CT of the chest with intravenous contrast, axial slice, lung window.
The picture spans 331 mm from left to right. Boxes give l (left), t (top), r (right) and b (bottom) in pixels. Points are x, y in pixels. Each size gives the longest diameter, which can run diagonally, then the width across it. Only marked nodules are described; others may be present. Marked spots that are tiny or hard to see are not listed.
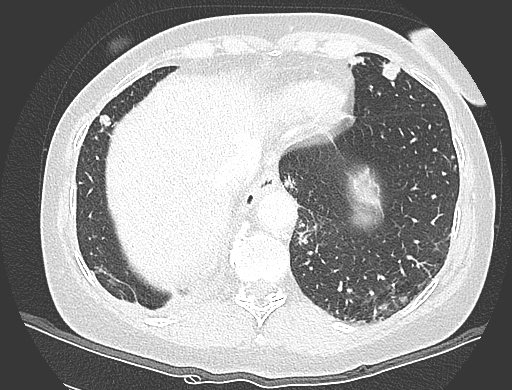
- Findings: This slice shows at least four nodules. (1) 9 mm lung nodule in the right lower lung, anterior, within l=100, t=114, r=110, b=125. (2) Lung nodule, 5 mm, at (286, 183). (3) Lung nodule, 9 by 6 mm, in the left lower lung, anterior, within l=351, t=57, r=364, b=65. (4) 13 by 12 mm lung nodule in the left lower lung, anterior, against the costal pleura, within l=382, t=62, r=401, b=80.
- Impression: Multiple pulmonary nodules in both lungs, up to 13 mm here.